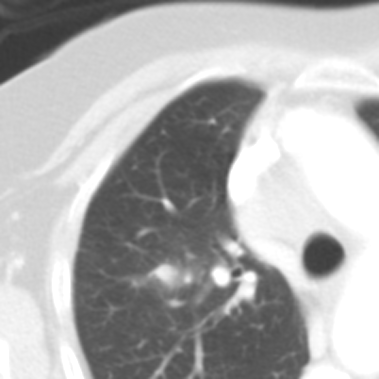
CT of the chest, six enlarged axial slices from top to bottom, lung window settings.
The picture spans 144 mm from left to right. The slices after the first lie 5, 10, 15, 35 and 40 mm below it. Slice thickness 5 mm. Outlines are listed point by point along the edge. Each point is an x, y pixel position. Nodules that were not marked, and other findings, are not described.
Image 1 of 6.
There is a solid mass in the lung, measuring about 12 x 10 mm. Its outline runs through 149,274 150,278 157,280 166,289 172,289 180,276 180,268 172,264 163,264.
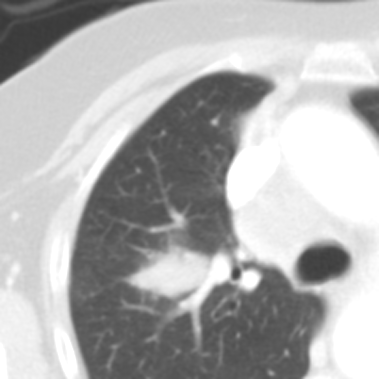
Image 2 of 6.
About 29 x 15 mm here. Its edge follows 208,262 189,253 182,256 173,255 162,259 161,262 139,274 136,283 143,289 154,289 166,295 195,289 202,284 208,274.
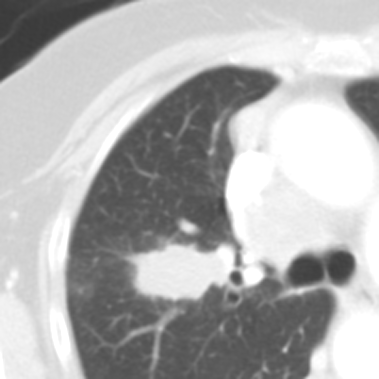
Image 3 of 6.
At this level it is about 39 x 25 mm. It is dense throughout, with no ground-glass part. Outline: 127,258 134,270 134,287 144,299 173,303 198,301 211,288 223,287 227,280 227,268 218,254 201,251 194,243 178,245 169,241 159,249.
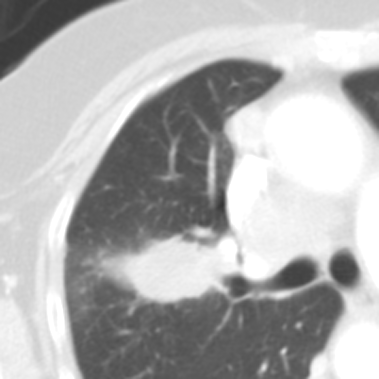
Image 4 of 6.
The mass measures about 42 x 25 mm here. Its edge follows 121,266 136,289 154,301 200,297 211,288 221,289 221,277 231,272 219,247 201,249 178,238 159,243.
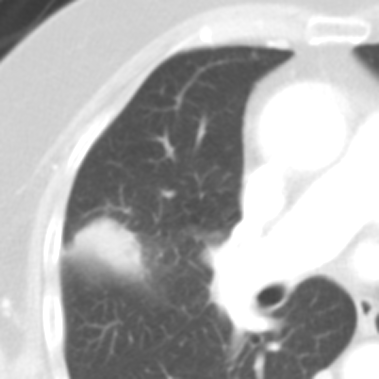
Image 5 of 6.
It measures about 34 x 22 mm on this slice. Outline: 64,248 66,259 72,259 96,272 115,274 138,282 148,276 144,249 137,233 108,215 102,215 78,230.
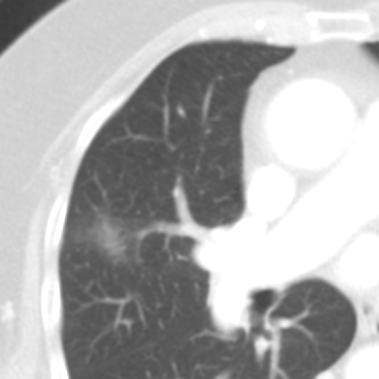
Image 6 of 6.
The mass measures about 19 x 13 mm here. Outline: 102,219 94,235 98,247 116,262 126,263 127,232 116,221.
Conclusion: Solid mass in the lung, up to 42 mm on these images.